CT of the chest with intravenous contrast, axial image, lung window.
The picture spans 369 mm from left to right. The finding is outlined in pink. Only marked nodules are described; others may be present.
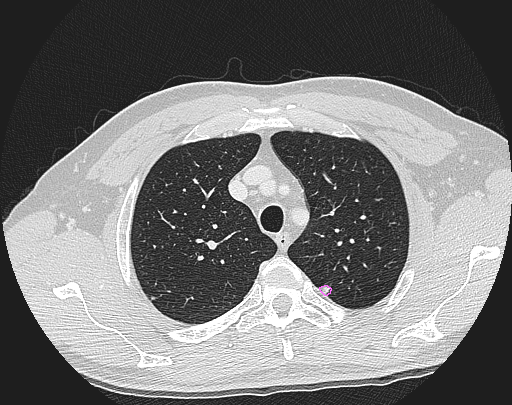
This slice shows a lung nodule of about 0.7 x 0.6 cm in the left upper lung, posteriorly, abutting the mediastinal or hilar structures.